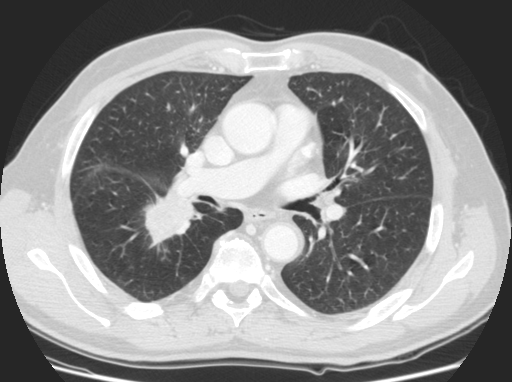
CT of the lungs with intravenous contrast, whole-chest slice followed by magnified views.
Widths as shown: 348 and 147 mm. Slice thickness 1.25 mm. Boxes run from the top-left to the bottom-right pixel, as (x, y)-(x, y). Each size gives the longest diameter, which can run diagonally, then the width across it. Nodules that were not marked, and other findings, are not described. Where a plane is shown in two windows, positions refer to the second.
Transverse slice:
There is a solid mass in the right lung, measuring about 4.0 x 2.8 cm. It lies within (145, 194)-(193, 246).
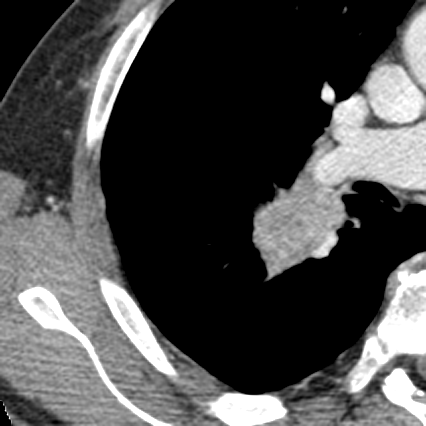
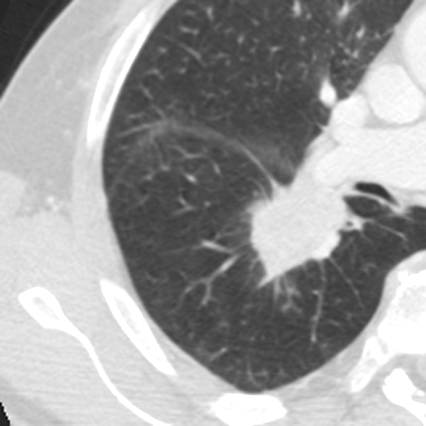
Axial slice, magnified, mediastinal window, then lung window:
A solid mass is seen in the lung; it measures about 4.0 x 2.8 cm on this slice. It is of soft-tissue attenuation, about 80 HU. It lies within (250, 179)-(346, 283).
Impression: Solid mass in the right lung, up to 4.0 cm on these images.